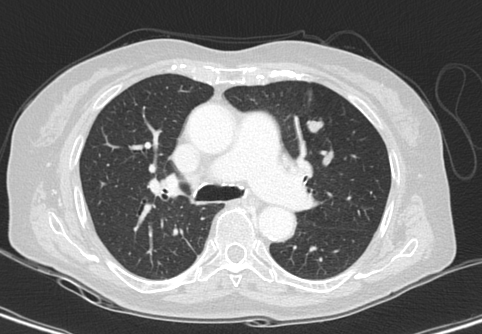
CT of the lungs, series of four axial images, cranial to caudal, lung window (level -500, width 1500 HU).
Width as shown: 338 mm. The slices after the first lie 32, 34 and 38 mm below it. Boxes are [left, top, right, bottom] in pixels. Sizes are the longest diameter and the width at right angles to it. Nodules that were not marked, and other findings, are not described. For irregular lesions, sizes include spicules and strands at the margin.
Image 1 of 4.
No marked nodule on this slice.
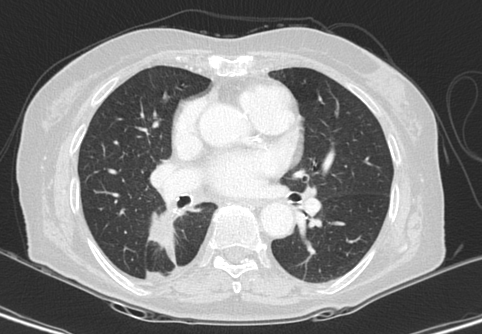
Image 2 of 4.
Solid mass in the right lung, posteriorly, about 24 x 17 mm. Its bounding box is [149, 214, 173, 248].
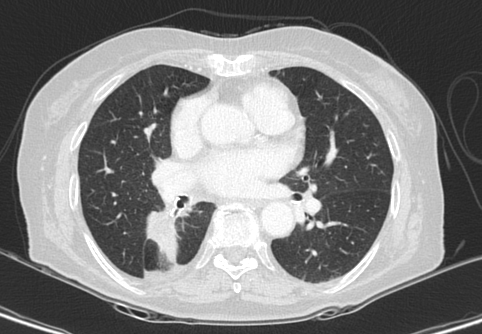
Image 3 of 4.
At this level it is about 30 x 23 mm. It is of uniform soft-tissue density and hides the vessels within it. It lies within [148, 213, 175, 251].
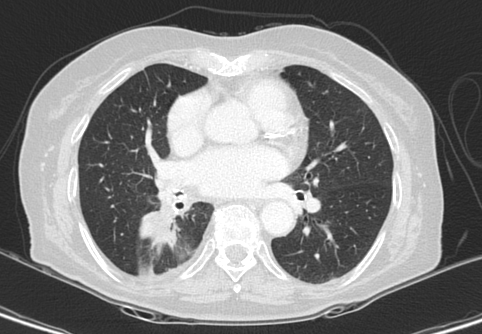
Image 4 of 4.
The mass measures about 27 x 25 mm here. It lies within [142, 210, 174, 245].
IMPRESSION: Solid mass in the right lung, up to 30 mm on these images.